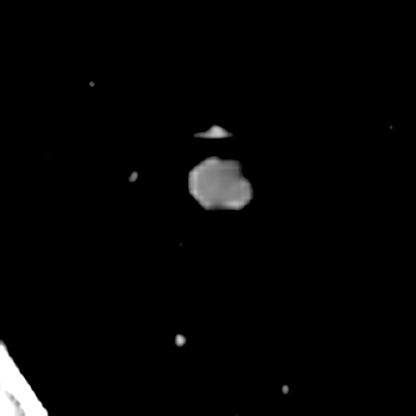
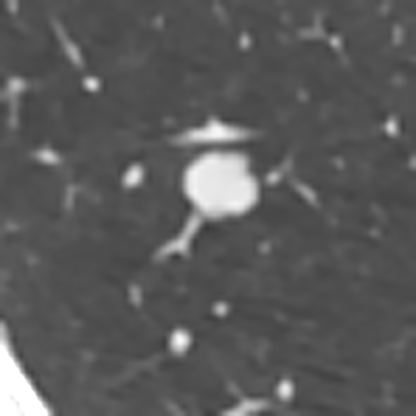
Thoracic CT, targeted axial image, mediastinal window, then lung window.
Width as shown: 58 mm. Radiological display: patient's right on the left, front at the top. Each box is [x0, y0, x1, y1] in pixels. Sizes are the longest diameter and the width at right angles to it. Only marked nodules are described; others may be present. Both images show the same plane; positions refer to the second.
A solid nodule is seen in the lung, away from the chest wall; it measures about 11 by 10 mm on this slice. On the soft-tissue window it remains visible, about 50 HU. Position: [186, 157, 263, 224].